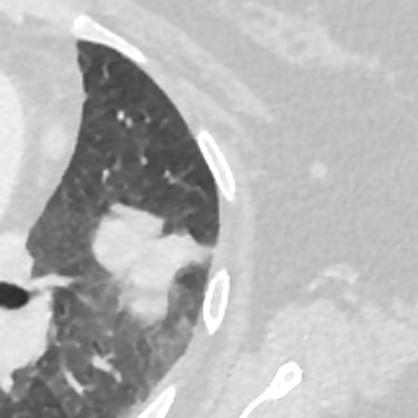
Thoracic CT, axial slice, magnified, lung window settings.
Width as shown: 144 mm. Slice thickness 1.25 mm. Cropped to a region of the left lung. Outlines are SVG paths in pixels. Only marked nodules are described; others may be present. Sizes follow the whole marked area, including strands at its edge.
Solid mass in the left lung, about 42 by 38 mm. Its outline runs through M117 206L121 218L101 225L93 241L95 251L121 282L136 284L129 295L132 306L151 322L166 314L175 274L210 251L188 237L161 240L160 219Z.